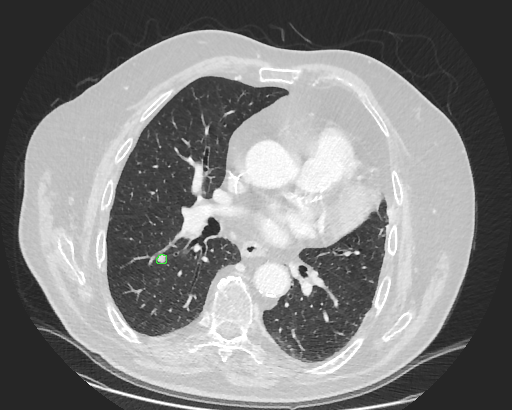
Chest CT with intravenous contrast, axial image, lung window.
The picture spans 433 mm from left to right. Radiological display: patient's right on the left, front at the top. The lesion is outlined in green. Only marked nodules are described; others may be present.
There is a solid lung nodule in the right mid lung, surrounded by aerated lung, measuring about 0.8 x 0.7 cm. It is of uniform soft-tissue density and hides the vessels within it.